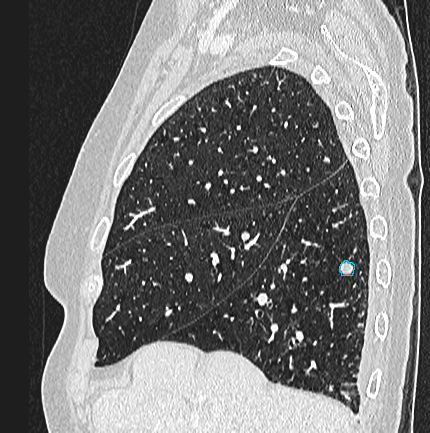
CT of the chest with intravenous contrast, sagittal reformatted image, lung window.
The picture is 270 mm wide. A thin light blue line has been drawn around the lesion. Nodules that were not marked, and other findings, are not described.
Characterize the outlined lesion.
A round solid nodule is seen in the lung, posteriorly; it measures about 9 mm on this plane.
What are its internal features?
It is dense throughout, with no ground-glass part.